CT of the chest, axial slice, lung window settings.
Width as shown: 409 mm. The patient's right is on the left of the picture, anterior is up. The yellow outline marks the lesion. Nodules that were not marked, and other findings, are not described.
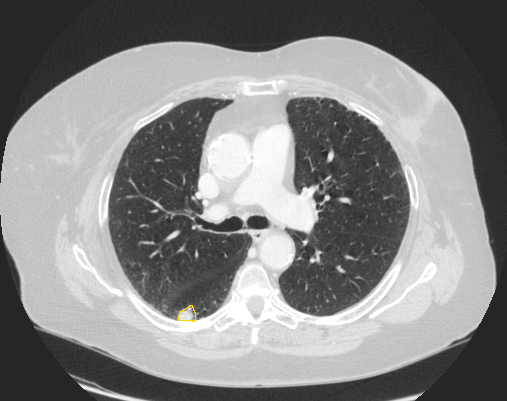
Findings: Lung nodule in the right lung, posteriorly, about 14 x 12 mm.